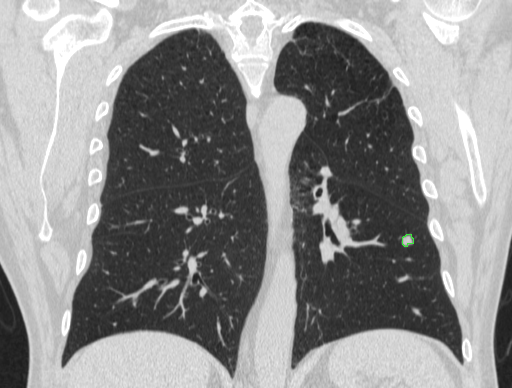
Chest CT, coronal reconstruction, lung window (level -450, width 1500 HU).
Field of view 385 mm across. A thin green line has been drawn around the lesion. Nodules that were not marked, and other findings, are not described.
Description: A solid pulmonary nodule is seen in the left lung; it measures about 9 mm on this plane. It is dense throughout, with no ground-glass part.